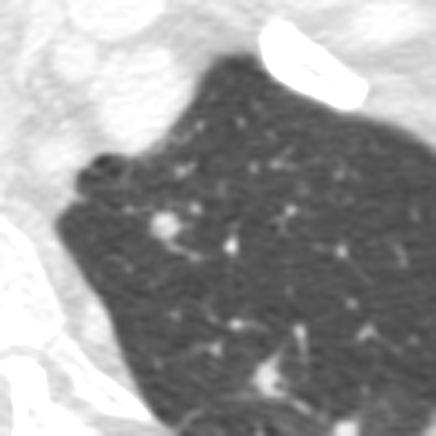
Chest CT, axial slice, magnified, lung window (level -600, width 1600 HU).
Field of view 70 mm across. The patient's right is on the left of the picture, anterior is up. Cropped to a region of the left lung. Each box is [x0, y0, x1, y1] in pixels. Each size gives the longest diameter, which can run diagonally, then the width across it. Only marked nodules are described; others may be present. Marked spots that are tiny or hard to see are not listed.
On this image: At least two nodules are seen on this slice. (1) Nodule, 6 mm, in the left lung, within [150, 211, 184, 246]. (2) 6 by 4 mm solid nodule in the left lung, within [255, 361, 281, 400].
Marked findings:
Multiple pulmonary nodules, up to 6 mm here.